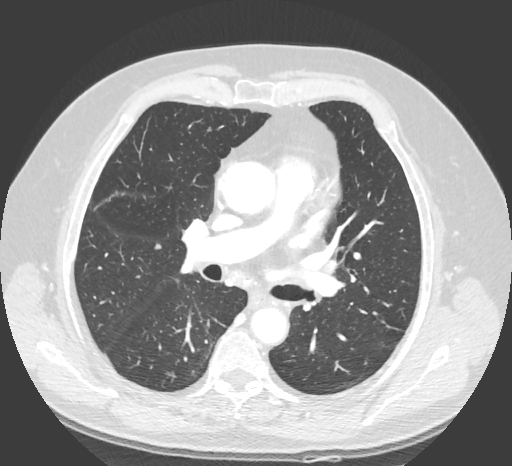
CT of the chest, contrast-enhanced, series of seven axial images, cranial to caudal, lung window (level -600, width 1600 HU).
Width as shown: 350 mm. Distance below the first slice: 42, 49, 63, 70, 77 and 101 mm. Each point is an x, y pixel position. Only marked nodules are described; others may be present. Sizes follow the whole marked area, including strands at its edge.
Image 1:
No marked nodule on this slice.
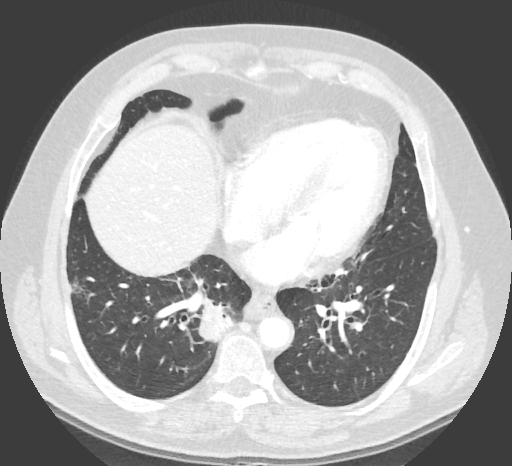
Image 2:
A solid mass is seen in the right lower zone; it measures about 31 by 25 mm on this slice. It is larger on the slices below. Position: (214, 327).
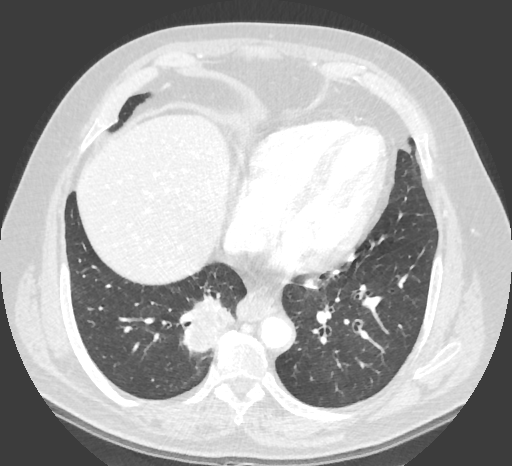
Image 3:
At this level it is about 39 by 31 mm. Position: (211, 321).
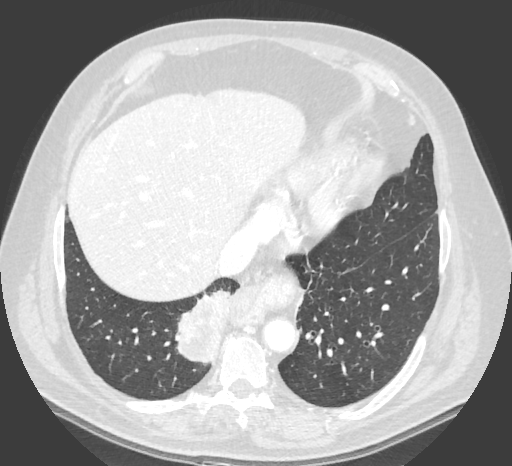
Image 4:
At this level it is about 52 by 36 mm. It lies at (202, 331).
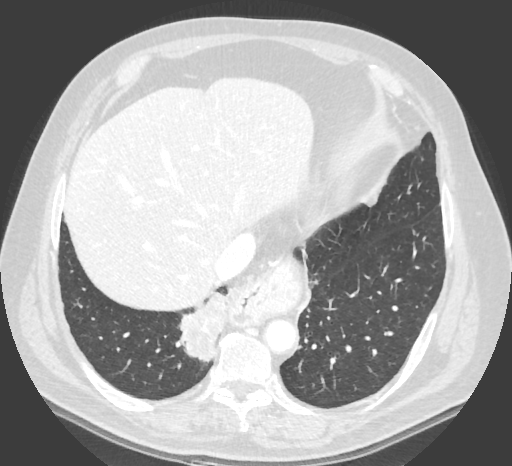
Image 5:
At this level it is about 47 by 33 mm. It is of uniform soft-tissue density and hides the vessels within it. Position: (200, 329).
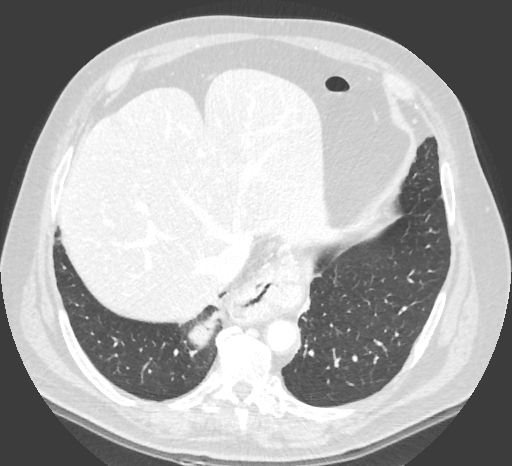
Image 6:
The mass measures about 29 by 14 mm here. This slice passes near its lower edge. Location on the image: (201, 334).
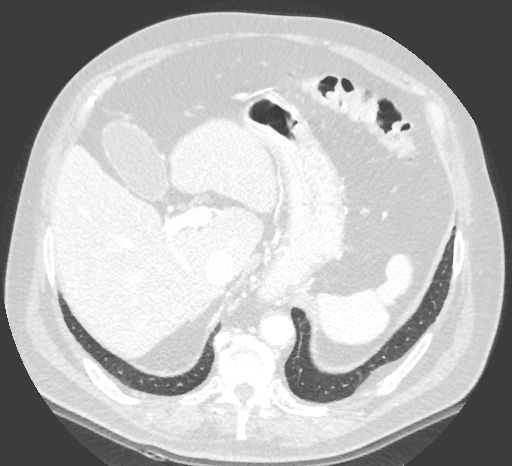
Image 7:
No marked nodule on this slice.
Summary: Solid mass in the right lower zone. It has a volume of about 35 mL and a craniocaudal extent of 55 mm.